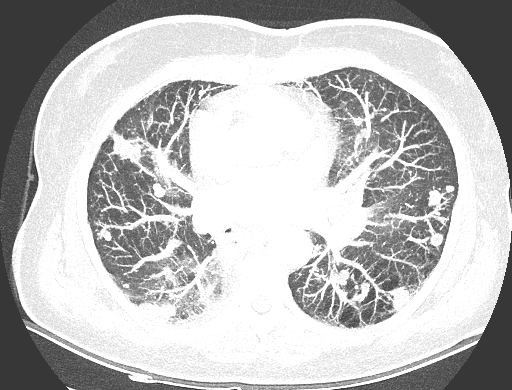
Chest CT, axial MIP over 12 mm, lung window (level -600, width 1500 HU).
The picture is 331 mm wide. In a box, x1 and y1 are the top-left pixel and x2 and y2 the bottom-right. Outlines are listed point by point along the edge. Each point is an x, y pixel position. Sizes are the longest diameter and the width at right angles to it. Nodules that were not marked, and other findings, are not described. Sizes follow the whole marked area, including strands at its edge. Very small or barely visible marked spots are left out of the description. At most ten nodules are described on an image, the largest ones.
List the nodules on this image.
This projection shows many lesions. (1) 10 x 6 mm nodule in the right lung, within x1=100 y1=229 x2=112 y2=241. (2) Solid nodule, 26 x 20 mm, in the right lung, anterior, outline 114,130 111,135 114,144 113,155 119,154 120,157 129,159 132,163 140,159 144,145 134,140 133,145 129,138 125,139. (3) Mass, 33 x 15 mm, in the right lung, posteriorly, outline 127,306 134,313 160,325 166,325 166,321 169,318 174,318 177,316 177,309 169,303 163,303 161,305 148,304 142,307 129,301. (4) Cluster of touching nodules or irregular nodule, 23 x 15 mm, in the right lung, outline 157,147 152,158 158,159 158,170 165,178 164,180 167,180 177,174 177,163 172,164 168,156 171,151 170,147 167,148 166,153 160,147. (5) Nodule, 14 x 9 mm, in the left mid zone, anteriorly, outline 365,128 360,129 360,133 356,136 357,143 355,146 361,144 364,138 368,139 370,137 370,132. (6) 16 x 9 mm cluster of touching nodules or irregular nodule in the left mid lung, posteriorly, outline 367,282 364,282 361,285 360,294 354,294 354,301 358,301 359,303 361,303 366,297 368,297 370,284. (7) Nodule, 16 x 15 mm, in the left mid zone, posterior, outline 402,287 392,291 390,294 393,296 392,306 396,311 403,308 412,299 412,294 407,289 403,289. (8) Nodule, 13 x 12 mm, in the left mid zone, outline 438,189 430,190 428,193 428,206 441,205 441,199 443,195. (9) 10 x 8 mm nodule in the left mid lung, within x1=431 y1=233 x2=444 y2=246. (10) Nodule, 6 mm, in the left lung, within x1=445 y1=185 x2=454 y2=193.